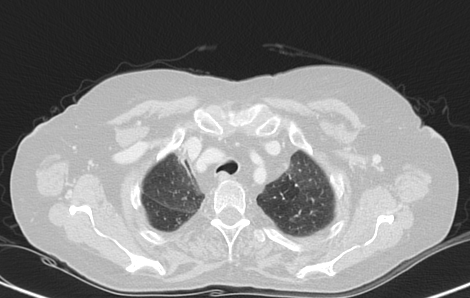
Thoracic CT, series of seven axial images, cranial to caudal, lung window (level -450, width 1500 HU).
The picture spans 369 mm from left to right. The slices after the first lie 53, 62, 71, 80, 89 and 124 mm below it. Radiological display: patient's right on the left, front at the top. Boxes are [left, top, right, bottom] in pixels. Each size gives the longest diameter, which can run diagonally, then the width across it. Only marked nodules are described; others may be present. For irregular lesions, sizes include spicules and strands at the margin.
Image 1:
No marked nodule on this slice.
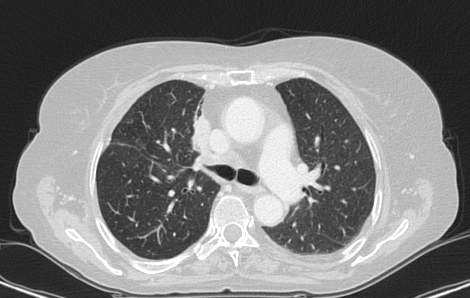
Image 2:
This slice shows an irregularly shaped solid mass of about 3.6 x 1.5 cm in the right lung. It is dense throughout, with no ground-glass part. Location on the image: [193, 112, 211, 157].
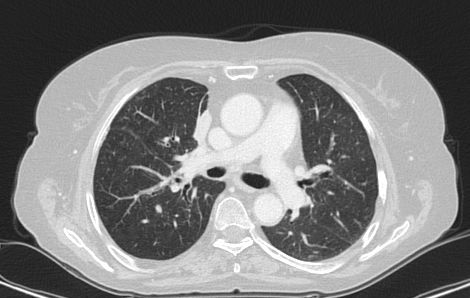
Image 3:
The mass measures about 3.3 x 1.4 cm here. Position: [194, 109, 212, 151].
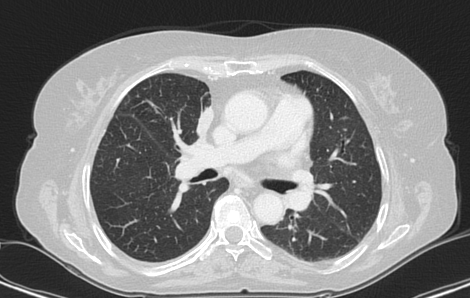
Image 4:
At this level it is about 2.9 x 1.1 cm. Its bounding box is [198, 107, 213, 143].
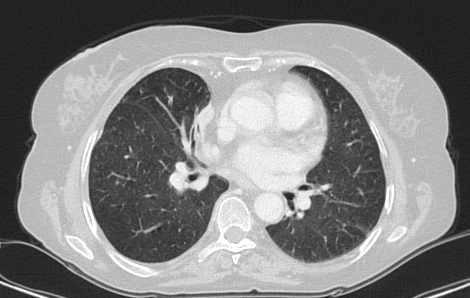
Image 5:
The mass measures about 3.4 x 1.4 cm here. Position: [196, 102, 214, 144].
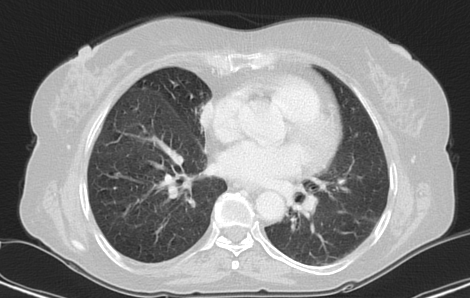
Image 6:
The mass measures about 2.1 x 0.7 cm here. It is larger on the slices above. Position: [201, 102, 212, 128].
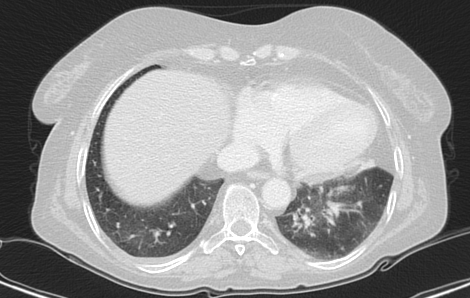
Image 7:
No nodule is marked on this slice.
Summary: Solid mass in the right lung, up to 3.6 cm on these images.